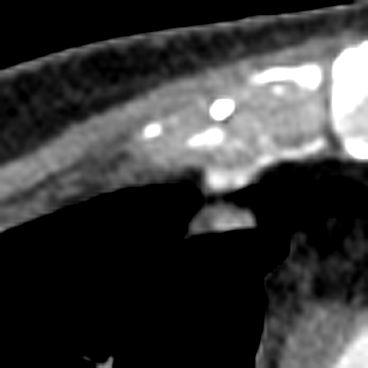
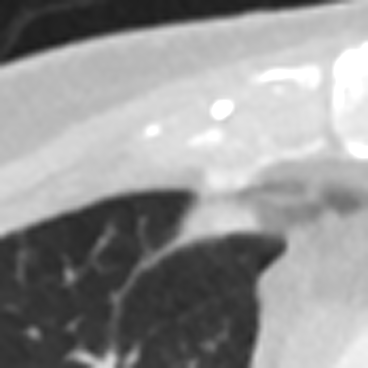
Thoracic CT, one nodule in several planes.
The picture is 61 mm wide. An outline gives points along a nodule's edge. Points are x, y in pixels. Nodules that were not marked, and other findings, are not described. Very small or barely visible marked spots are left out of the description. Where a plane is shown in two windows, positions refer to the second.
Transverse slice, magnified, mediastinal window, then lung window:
A solid nodule is seen in the lung; it measures about 11 x 6 mm on this slice. It is of uniform soft-tissue density and hides the vessels within it. Its edge follows 191,234 229,236 252,231 257,222 237,203 214,203 204,208.
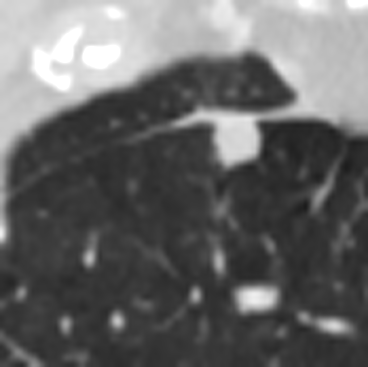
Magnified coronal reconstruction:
A solid nodule is seen in the lung; it measures about 10 x 8 mm on this plane. Its edge follows 221,115 224,159 254,161 261,138 252,117.
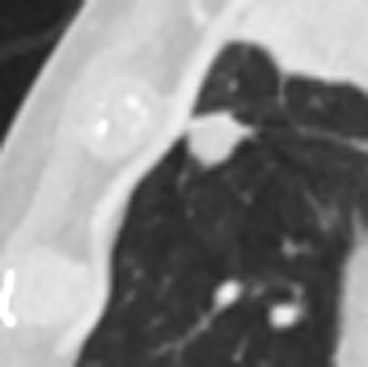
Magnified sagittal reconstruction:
There is a solid nodule in the lung, measuring about 9 mm. Its outline runs through 193,121 200,159 229,161 241,136 240,123 227,114.
Conclusion: Solid nodule in the lung. It is 11 x 6 mm at its widest and spans 8 mm craniocaudally.